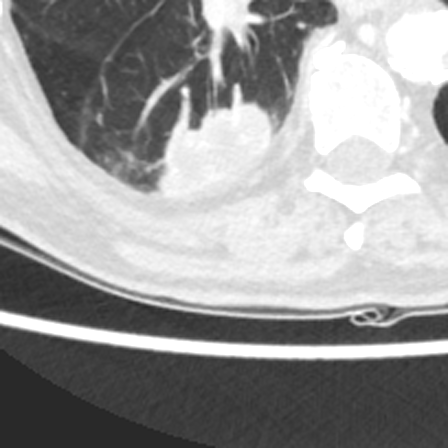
CT of the lungs, five magnified axial slices from top to bottom, lung window settings.
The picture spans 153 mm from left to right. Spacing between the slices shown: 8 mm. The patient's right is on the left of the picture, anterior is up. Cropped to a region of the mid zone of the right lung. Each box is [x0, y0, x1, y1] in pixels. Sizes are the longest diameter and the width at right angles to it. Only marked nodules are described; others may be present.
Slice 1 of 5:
There is a solid mass in the right mid zone, measuring about 46 by 28 mm. Location on the image: [158, 101, 274, 197].
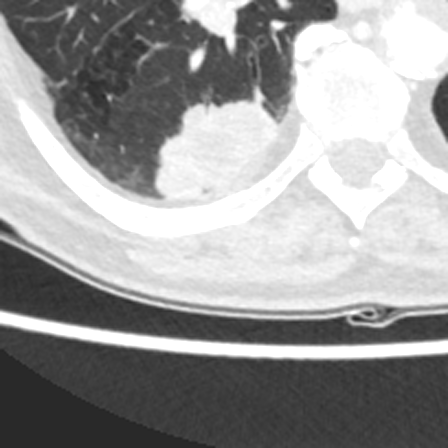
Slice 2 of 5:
There is a solid mass in the mid zone of the right lung, measuring about 50 by 32 mm. It is dense throughout, with no ground-glass part. Location on the image: [156, 86, 280, 199].
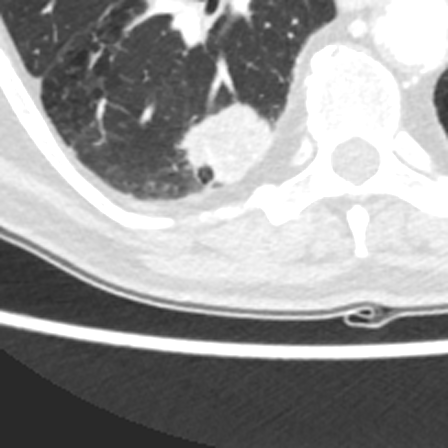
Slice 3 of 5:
Solid mass in the right mid zone, about 34 by 27 mm. Position: [178, 103, 276, 186].
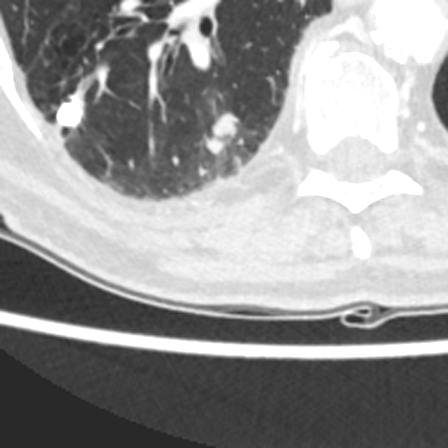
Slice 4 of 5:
Two nodules are seen on this slice. (1) Lung nodule, 13 by 10 mm, in the right lung, subpleural, within [59, 94, 87, 129]. (2) Solid lung nodule, 15 by 9 mm, in the mid zone of the right lung, within [207, 114, 238, 155].
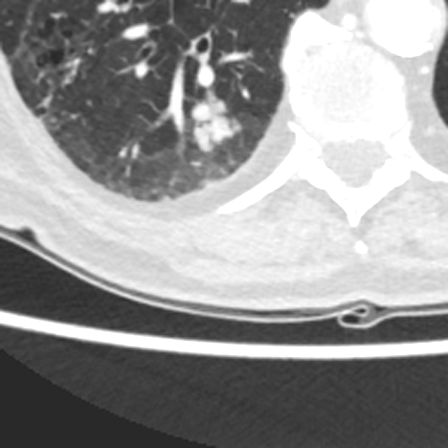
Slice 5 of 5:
Solid lung nodule in the mid zone of the right lung, about 22 by 17 mm. It is larger on the slices above. It lies within [193, 91, 241, 153].
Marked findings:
Multiple pulmonary lesions in the right lung.